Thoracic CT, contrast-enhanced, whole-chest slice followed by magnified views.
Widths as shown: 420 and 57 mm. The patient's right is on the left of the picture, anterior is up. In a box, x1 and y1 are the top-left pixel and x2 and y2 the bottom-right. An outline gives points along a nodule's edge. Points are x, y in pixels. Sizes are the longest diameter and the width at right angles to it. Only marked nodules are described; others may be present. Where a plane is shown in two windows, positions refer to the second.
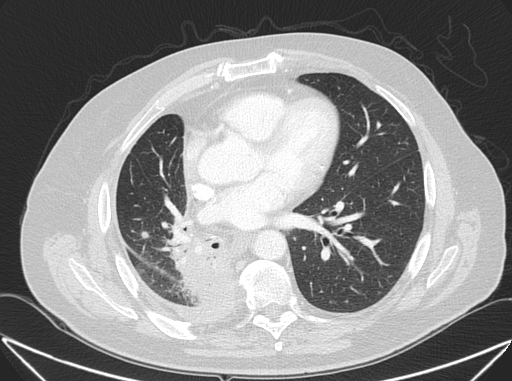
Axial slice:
This slice shows a solid lung nodule of about 6 mm in the right lung. Position: x1=141 y1=232 x2=148 y2=238.
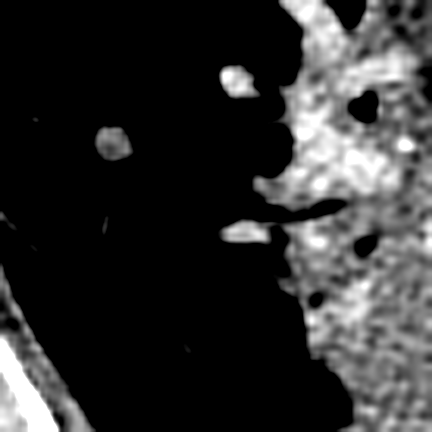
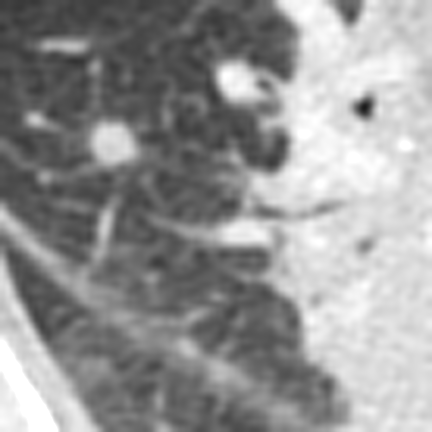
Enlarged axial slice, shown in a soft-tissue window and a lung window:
Solid lung nodule in the right lung, about 6 mm. Its edge follows 101,127 90,151 95,166 134,167 137,150 119,125.
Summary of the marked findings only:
Solid lung nodule in the right lung, up to 6 mm on these images.